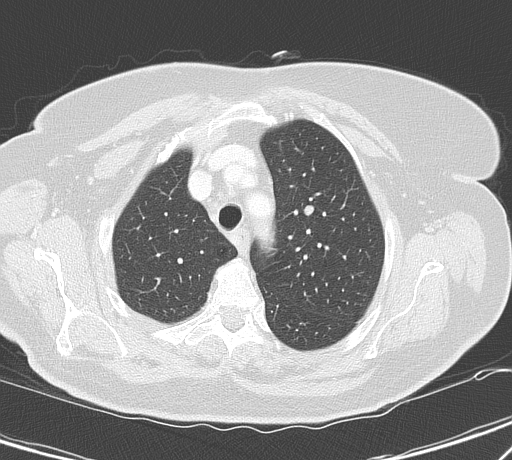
Chest CT, series of six axial images, cranial to caudal, lung window.
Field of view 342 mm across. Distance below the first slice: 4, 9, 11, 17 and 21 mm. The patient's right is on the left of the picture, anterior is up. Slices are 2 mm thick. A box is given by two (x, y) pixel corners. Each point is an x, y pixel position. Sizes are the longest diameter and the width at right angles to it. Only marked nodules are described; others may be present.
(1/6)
This slice shows a nodule of about 0.9 x 0.6 cm in the left upper lung, away from the chest wall. Location on the image: (304, 205)-(313, 216).
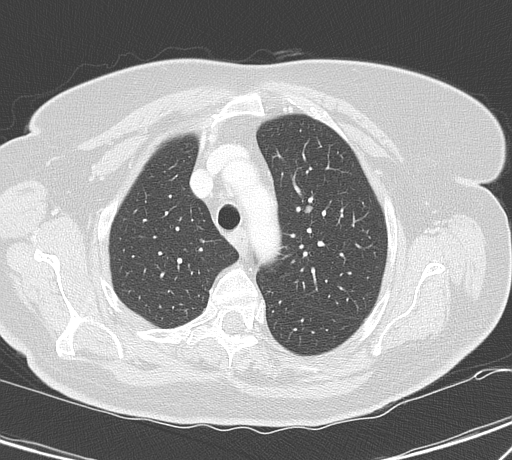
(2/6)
Nodule in the left upper lung, about 0.7 x 0.5 cm. It lies within (305, 206)-(313, 213).
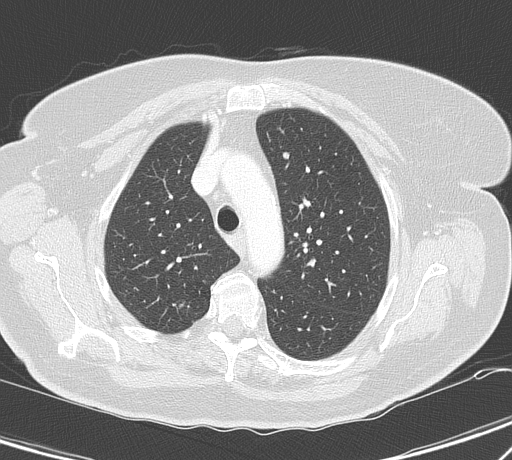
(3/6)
Two nodules are seen on this slice. (1) 0.4 x 0.3 cm solid nodule in the upper zone of the right lung, posterior, at (182, 305). (2) Nodule, 0.6 x 0.5 cm, in the left upper zone, anteriorly, surrounded by aerated lung, within (283, 152)-(290, 160).
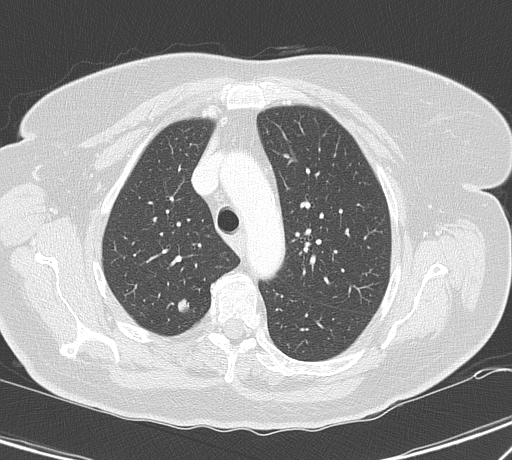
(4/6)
There are two pulmonary nodules on this slice. (1) 1.0 x 0.8 cm solid nodule in the right upper zone, posteriorly, within (178, 299)-(189, 312). (2) 0.4 x 0.4 cm nodule in the left upper zone, anteriorly, at (287, 156).
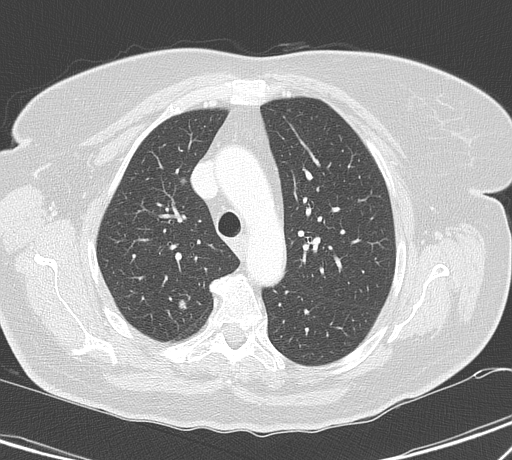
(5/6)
This slice shows two pulmonary nodules. (1) 0.6 x 0.6 cm solid nodule in the upper zone of the right lung, posterior, within (178, 300)-(185, 309). (2) Nodule, 0.5 x 0.4 cm, in the upper zone of the right lung, within (180, 178)-(186, 185).
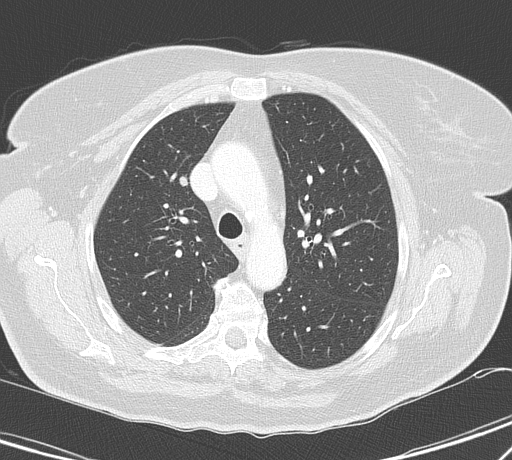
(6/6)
An oval nodule is seen in the upper zone of the right lung, abutting the mediastinal or hilar structures; it measures about 0.8 x 0.6 cm on this slice. Its bounding box is (180, 176)-(188, 187).
Impression: Multiple pulmonary nodules in both lungs.